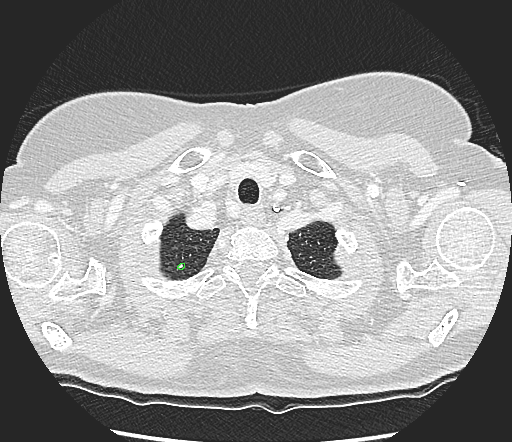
Thoracic CT with intravenous contrast, transverse slice, lung window (level -500, width 1500 HU).
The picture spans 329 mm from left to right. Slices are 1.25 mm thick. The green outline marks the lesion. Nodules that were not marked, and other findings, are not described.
A nodule is seen in the right upper lobe, posterior; it measures about 4 x 2 mm on this slice.